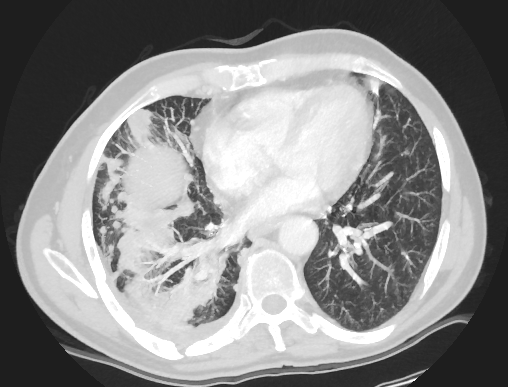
Thoracic CT, 9 mm axial MIP, lung window (level -450, width 1500 HU).
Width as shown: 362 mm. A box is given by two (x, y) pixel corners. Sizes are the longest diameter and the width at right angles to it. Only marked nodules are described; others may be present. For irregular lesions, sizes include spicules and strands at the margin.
At least three lesions are seen on this projection. (1) Nodule, 6 mm, in the basal zone of the right lung, within (100, 226)-(107, 234). (2) Irregular mass or group of merging nodules, 86 by 64 mm, in the right basal zone, within (101, 155)-(196, 268). (3) 30 by 22 mm lesion in the basal zone of the right lung, within (127, 108)-(154, 149).